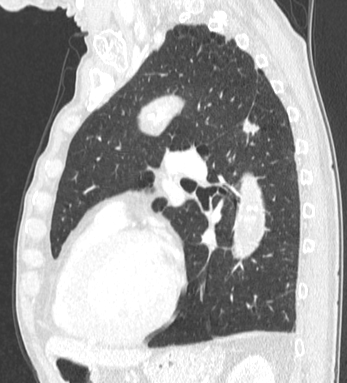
Thoracic CT, sagittal reformatted image, lung window (level -600, width 1500 HU).
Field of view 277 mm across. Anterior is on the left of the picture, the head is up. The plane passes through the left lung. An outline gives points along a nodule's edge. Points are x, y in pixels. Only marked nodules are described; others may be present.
- Findings: This plane shows a solid nodule of about 1.4 x 1.2 cm in the left upper zone, posterior.
- Appearance: It is of uniform soft-tissue density and hides the vessels within it.
- Position: Its outline runs through 245,120 245,122 243,124 243,129 247,135 255,134 259,129 259,126 257,124 251,124 249,122 249,120.